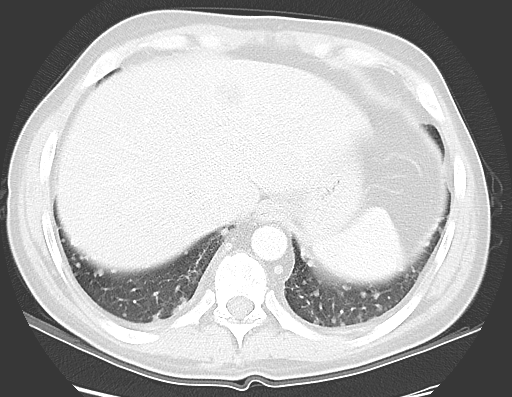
Thoracic CT, axial image, lung window (level -600, width 1500 HU).
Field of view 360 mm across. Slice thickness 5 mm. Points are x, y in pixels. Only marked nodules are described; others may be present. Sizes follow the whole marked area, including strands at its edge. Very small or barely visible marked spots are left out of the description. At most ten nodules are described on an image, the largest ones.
On this image: This slice shows many nodules. (1) Cluster of touching nodules or irregular nodule, 1.2 x 0.6 cm, in the right basal zone, at (100, 272). (2) Nodule, 0.6 x 0.6 cm, in the right basal zone, posterior, in contact with the chest wall pleura, at (155, 318). (3) 1.6 x 0.6 cm cluster of touching nodules or irregular nodule in the basal zone of the right lung, posteriorly, at (183, 301). (4) 0.7 x 0.6 cm nodule in the basal zone of the right lung, at (225, 232). (5) 1.3 x 0.6 cm cluster of touching nodules or irregular nodule in the left basal lung, at (310, 263). (6) 0.6 x 0.5 cm nodule in the left basal zone, at (316, 292). (7) Nodule, 0.6 x 0.5 cm, in the left basal zone, posterior, abutting the pleura, at (317, 322). (8) Nodule, 0.7 x 0.5 cm, in the left basal lung, posteriorly, at (347, 288). (9) Nodule, 0.6 x 0.4 cm, in the left basal zone, at (376, 294). (10) 0.6 x 0.5 cm nodule in the left basal zone, at (380, 307).
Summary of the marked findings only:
Multiple pulmonary nodules in both lungs, up to 1.6 cm here.